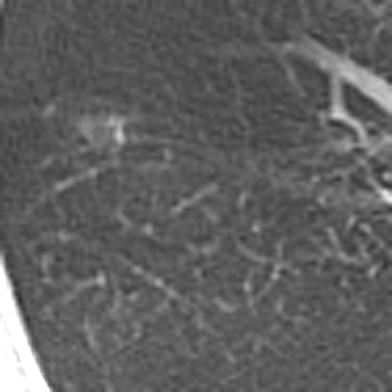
Thoracic CT, targeted axial slice, lung window settings.
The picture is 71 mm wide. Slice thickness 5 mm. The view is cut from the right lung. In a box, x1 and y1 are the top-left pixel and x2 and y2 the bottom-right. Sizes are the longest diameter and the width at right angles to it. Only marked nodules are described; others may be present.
Nodule in the right lung, surrounded by aerated lung, about 9 x 6 mm. Position: x1=80 y1=114 x2=125 y2=145.